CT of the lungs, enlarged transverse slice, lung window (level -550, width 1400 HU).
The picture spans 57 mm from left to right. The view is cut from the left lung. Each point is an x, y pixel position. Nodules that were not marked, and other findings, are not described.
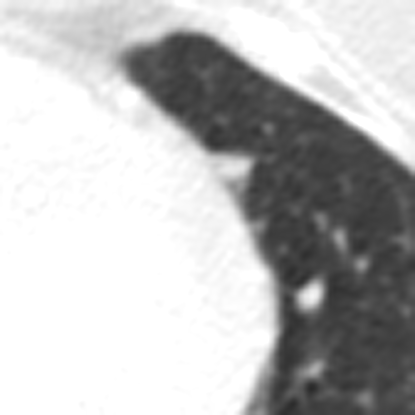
There is a nodule in the left lung, measuring about 5 mm. Location on the image: (235, 172).